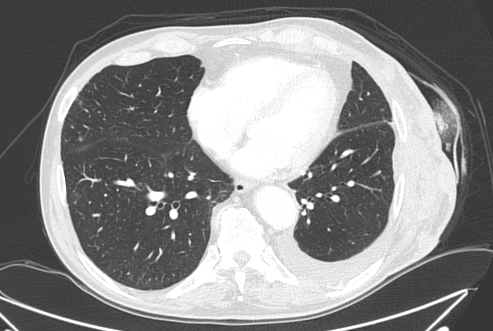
CT of the lungs with intravenous contrast, series of six axial images, cranial to caudal, lung window (level -600, width 1500 HU).
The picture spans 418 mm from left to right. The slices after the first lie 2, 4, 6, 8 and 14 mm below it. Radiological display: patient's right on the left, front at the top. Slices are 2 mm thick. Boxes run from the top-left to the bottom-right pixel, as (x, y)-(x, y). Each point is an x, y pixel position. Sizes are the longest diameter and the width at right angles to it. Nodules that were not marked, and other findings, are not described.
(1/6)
This slice shows a nodule of about 0.5 x 0.4 cm in the right lower lung. This slice passes near its upper edge. Position: (80, 139).
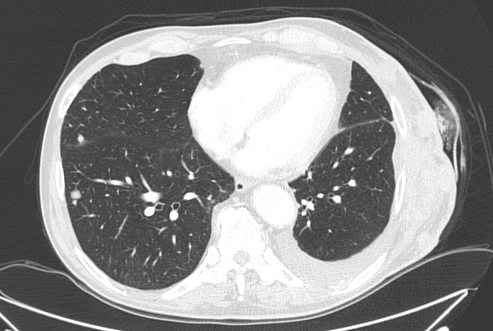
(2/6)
There are two pulmonary nodules on this slice. (1) Solid nodule, 1.0 x 1.0 cm, in the right lung, within (71, 189)-(81, 199). (2) Nodule, 0.8 x 0.5 cm, in the right lower lung, surrounded by aerated lung, at (81, 138).
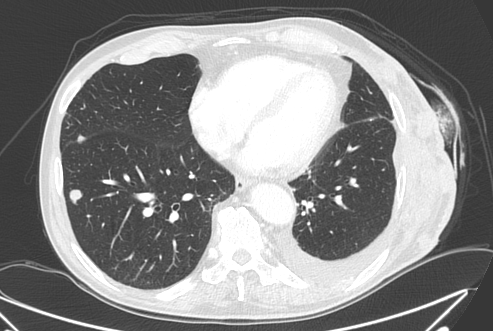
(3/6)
There are two pulmonary nodules on this slice. (1) 1.4 x 1.2 cm solid nodule in the right lung, subpleural, within (70, 190)-(83, 205). (2) 0.8 x 0.7 cm nodule in the right lower zone, surrounded by aerated lung, within (78, 135)-(86, 144).
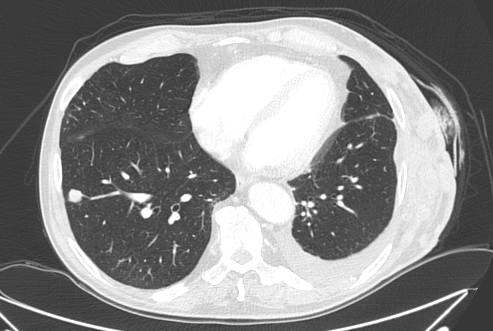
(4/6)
A round solid nodule is seen in the right lung, subpleural; it measures about 1.4 x 1.3 cm on this slice. It is of uniform soft-tissue density and hides the vessels within it. Position: (69, 189)-(81, 203).
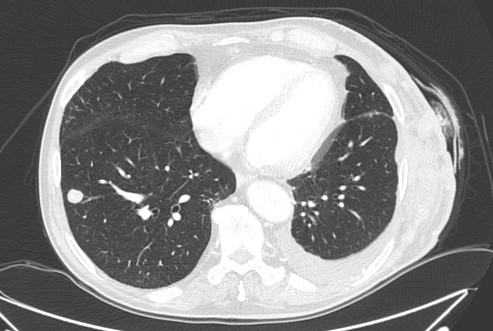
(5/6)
This slice shows a rounded solid nodule of about 1.4 x 1.3 cm in the right lung, peripheral. Its bounding box is (68, 189)-(83, 203).
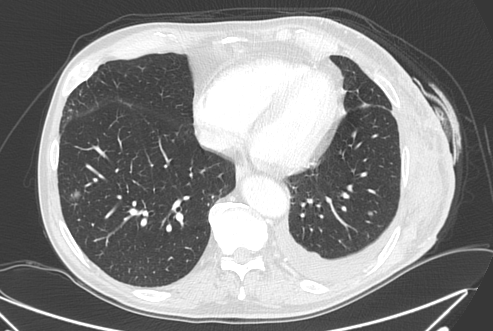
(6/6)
There are two pulmonary nodules on this slice. (1) Solid nodule, 0.7 x 0.6 cm, in the right lung, within (74, 191)-(80, 198). (2) Nodule, 0.4 x 0.4 cm, in the left lower lung, posterior, at (370, 212).
Impression: These slices show multiple nodules in both lungs.